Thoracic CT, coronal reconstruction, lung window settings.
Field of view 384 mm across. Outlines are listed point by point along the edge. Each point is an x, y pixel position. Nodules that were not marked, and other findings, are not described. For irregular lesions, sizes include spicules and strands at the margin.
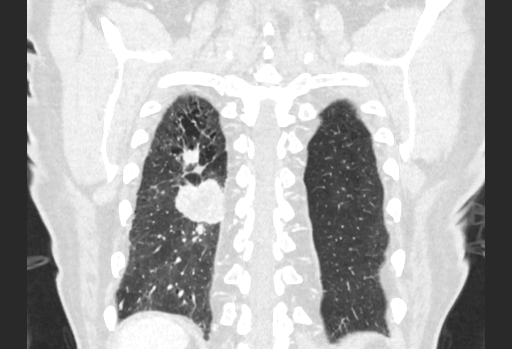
Findings: This plane shows at least two lesions. (1) 25 x 23 mm irregular nodule or cluster of touching nodules in the mid zone of the right lung, outline 176,157 183,160 184,167 189,164 195,165 193,169 185,170 182,176 189,172 201,173 208,164 198,162 198,149 193,151 185,148. (2) Irregular mass or group of merging nodules, 50 x 40 mm, in the right mid lung, outline 214,178 197,185 186,182 178,187 175,208 197,223 193,241 201,239 202,233 207,234 204,223 217,223 225,215 225,194.
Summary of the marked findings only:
Multiple pulmonary lesions in the right lung, up to 50 mm here.